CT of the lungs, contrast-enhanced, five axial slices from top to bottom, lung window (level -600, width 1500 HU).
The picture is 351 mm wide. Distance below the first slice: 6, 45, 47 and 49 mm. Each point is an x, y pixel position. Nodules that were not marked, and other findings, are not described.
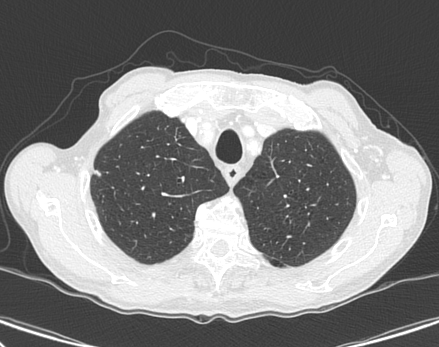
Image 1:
This slice shows a nodule of about 8 by 4 mm in the right upper lung, abutting the pleura. Location on the image: (98, 173).
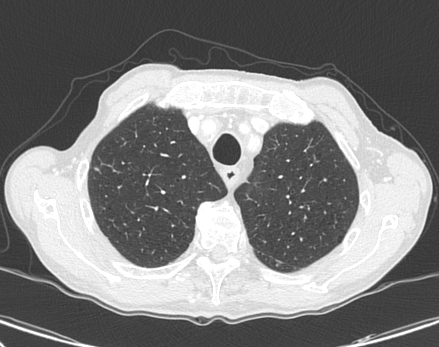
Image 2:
A nodule is seen in the upper zone of the right lung; it measures about 5 by 3 mm on this slice. It is larger on the slices above. Position: (98, 169).
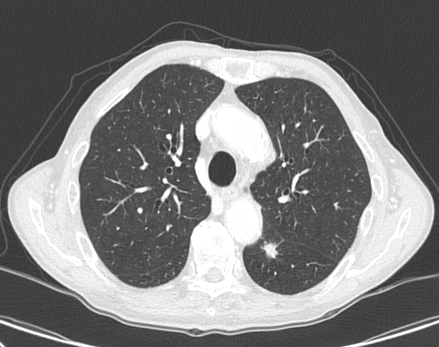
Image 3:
This slice shows a solid nodule of about 16 by 12 mm in the left upper zone, posteriorly. Position: (271, 250).
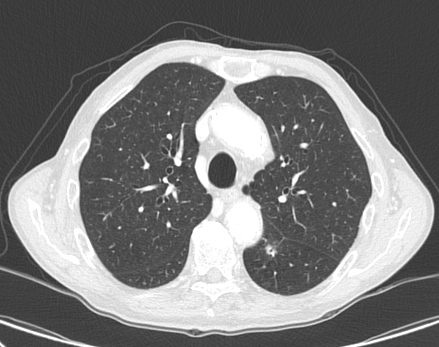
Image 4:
A solid nodule is seen in the left upper lung, posterior; it measures about 12 by 9 mm on this slice. Location on the image: (270, 250).
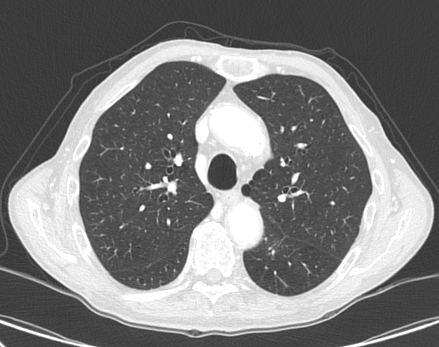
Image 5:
There is a solid nodule in the left upper lung, posteriorly, measuring about 7 by 4 mm. This slice passes near its lower edge. Location on the image: (271, 249).
Conclusion: These slices show multiple nodules in both lungs.